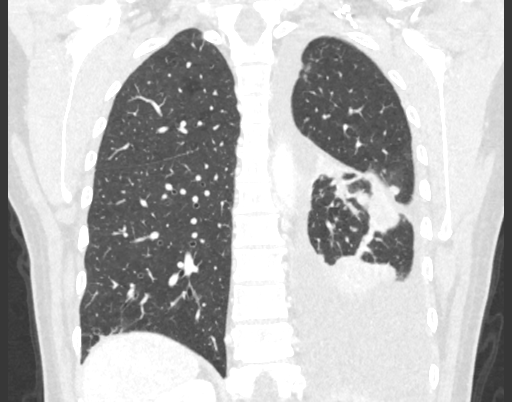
CT of the chest, contrast-enhanced, coronal reformat, lung window.
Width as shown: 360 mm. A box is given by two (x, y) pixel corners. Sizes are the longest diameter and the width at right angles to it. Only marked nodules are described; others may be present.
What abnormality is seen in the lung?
There is a solid nodule in the left lung, measuring about 7 mm.
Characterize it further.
It is of uniform soft-tissue density and hides the vessels within it.
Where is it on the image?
It lies within (390, 186)-(399, 195).